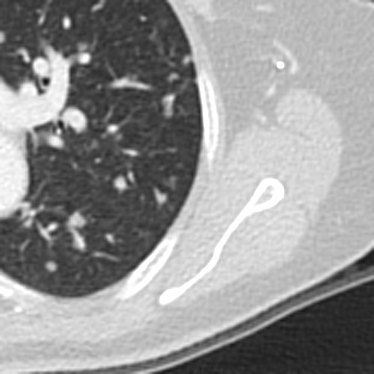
Thoracic CT, series of six magnified axial images, cranial to caudal, lung window (level -450, width 1500 HU).
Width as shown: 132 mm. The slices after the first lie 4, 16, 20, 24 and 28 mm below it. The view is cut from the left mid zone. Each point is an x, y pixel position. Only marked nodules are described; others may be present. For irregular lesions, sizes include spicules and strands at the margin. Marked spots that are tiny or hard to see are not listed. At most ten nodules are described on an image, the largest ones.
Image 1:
At least ten nodules are seen on this slice. (1) Irregular nodule or cluster of touching nodules, 9 by 7 mm, in the left lung, at (24, 207). (2) Lung nodule, 5 mm, in the left lung, peripheral, at (52, 266). (3) 7 by 5 mm lung nodule in the left lung, surrounded by aerated lung, at (77, 220). (4) 5 by 3 mm lung nodule in the left lung, at (77, 245). (5) Lung nodule, 4 mm, in the left lung, at (110, 238). (6) 6 mm lung nodule in the left lung, surrounded by aerated lung, at (121, 186). (7) Solid lung nodule, 6 by 4 mm, in the left mid lung, at (162, 198). (8) Lung nodule, 8 by 5 mm, in the left lung, at (168, 102). (9) Lung nodule, 3 mm, in the left lung, at (172, 183). (10) Lung nodule, 4 mm, in the left lung, at (187, 61).
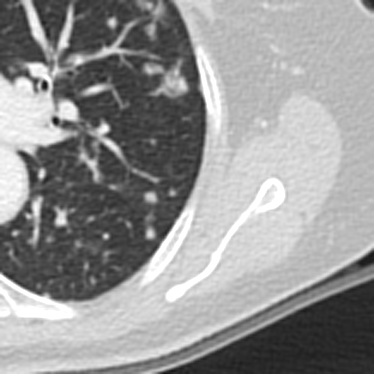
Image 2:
At least nine nodules are seen on this slice. (1) 3 mm lung nodule in the left lung, at (12, 70). (2) Lung nodule, 3 mm, in the left lung, at (16, 234). (3) Lung nodule, 2 mm, in the left lung, at (50, 240). (4) 3 mm lung nodule in the left lung, at (80, 245). (5) Lung nodule, 5 mm, in the left lung, away from the chest wall, at (113, 24). (6) 5 mm solid lung nodule in the left mid lung, at (152, 198). (7) 11 by 5 mm cluster of touching nodules or irregular nodule in the left mid zone, at (151, 234). (8) Lung nodule, 13 by 9 mm, in the left lung, close to the pleura, at (151, 30). (9) 18 by 14 mm irregular nodule or cluster of touching nodules in the left lung, subpleural, at (174, 85).
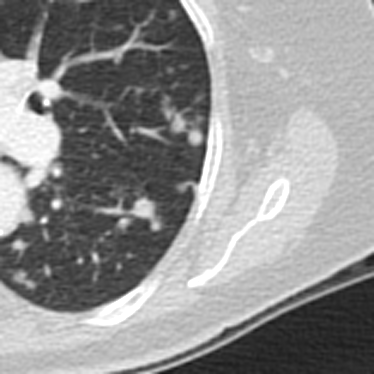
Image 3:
This slice shows at least nine nodules. (1) 4 mm lung nodule in the left lung, at (20, 246). (2) 8 by 4 mm irregular nodule or cluster of touching nodules in the left lung, subpleural, at (21, 276). (3) 3 mm lung nodule in the left lung, at (140, 91). (4) Cluster of touching nodules or irregular nodule, 15 by 12 mm, in the left mid zone, at (145, 211). (5) 2 mm lung nodule in the left lung, at (171, 71). (6) Lung nodule, 3 mm, in the left lung, at (173, 18). (7) Cluster of touching nodules or irregular nodule, 14 by 10 mm, in the left lung, peripheral, at (179, 126). (8) Cluster of touching nodules or irregular nodule, 8 by 5 mm, in the left lung, at (182, 189). (9) Cluster of touching nodules or irregular nodule, 11 by 6 mm, in the left lung, peripheral, at (196, 137).
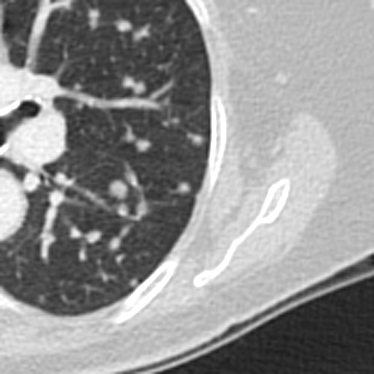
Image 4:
This slice shows many nodules. (1) Cluster of touching nodules or irregular nodule, 7 by 4 mm, in the left lung, surrounded by aerated lung, at (95, 14). (2) 6 by 4 mm lung nodule in the left lung, away from the chest wall, at (94, 235). (3) 7 mm solid lung nodule in the mid zone of the left lung, at (119, 189). (4) 5 mm solid lung nodule in the left mid zone, at (124, 210). (5) Solid lung nodule, 6 by 4 mm, in the left mid zone, at (131, 177). (6) 9 by 6 mm irregular nodule or cluster of touching nodules in the left lung, surrounded by aerated lung, at (140, 88). (7) Solid lung nodule, 5 mm, in the left mid zone, at (143, 210). (8) 5 mm lung nodule in the left lung, away from the chest wall, at (144, 146). (9) Lung nodule, 5 mm, in the left lung, at (185, 188). (10) 6 by 4 mm lung nodule in the left lung, at (198, 141).
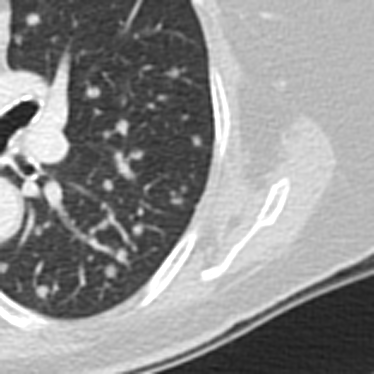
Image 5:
At least 12 nodules are seen on this slice. (1) 5 mm lung nodule in the left lung, at (35, 20). (2) 4 mm lung nodule in the left lung, at (43, 292). (3) Lung nodule, 5 mm, in the left lung, at (92, 92). (4) 4 mm solid lung nodule in the left mid zone, at (108, 186). (5) 5 mm lung nodule in the left lung, close to the pleura, at (112, 270). (6) 10 by 6 mm irregular nodule or cluster of touching nodules in the left lung, surrounded by aerated lung, at (122, 127). (7) 11 by 10 mm irregular nodule or cluster of touching nodules in the mid zone of the left lung, at (124, 165). (8) Lung nodule, 4 mm, in the left lung, at (174, 74). (9) 5 mm lung nodule in the left lung, peripheral, at (173, 202). (10) 5 mm lung nodule in the left lung, at (198, 143).
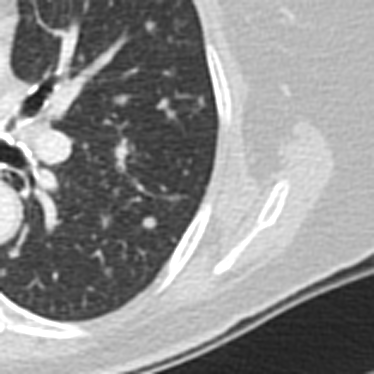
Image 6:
This slice shows at least seven nodules. (1) Lung nodule, 6 mm, in the left lung, surrounded by aerated lung, at (108, 223). (2) Lung nodule, 4 mm, in the left lung, at (109, 272). (3) 5 mm lung nodule in the left lung, at (122, 101). (4) 11 by 10 mm irregular nodule or cluster of touching nodules in the mid zone of the left lung, at (123, 154). (5) Lung nodule, 6 by 4 mm, in the left lung, peripheral, at (149, 223). (6) Lung nodule, 4 mm, in the left lung, at (173, 72). (7) Lung nodule, 4 mm, in the left lung, at (175, 199).
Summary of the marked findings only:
These slices show multiple nodules in the left lung.